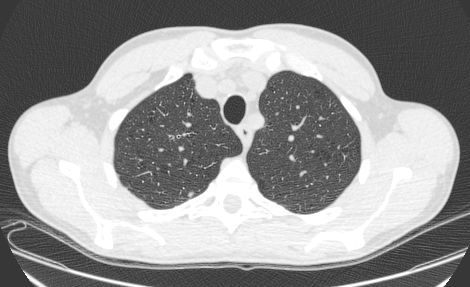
CT of the lungs, axial image, lung window (level -600, width 1500 HU).
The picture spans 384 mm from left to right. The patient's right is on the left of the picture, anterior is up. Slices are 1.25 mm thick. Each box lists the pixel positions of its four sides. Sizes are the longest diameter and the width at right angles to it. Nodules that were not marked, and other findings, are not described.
On this image: Solid nodule in the right lung, posteriorly, about 0.6 x 0.4 cm. Its bounding box is left=188, top=192, right=194, bottom=197.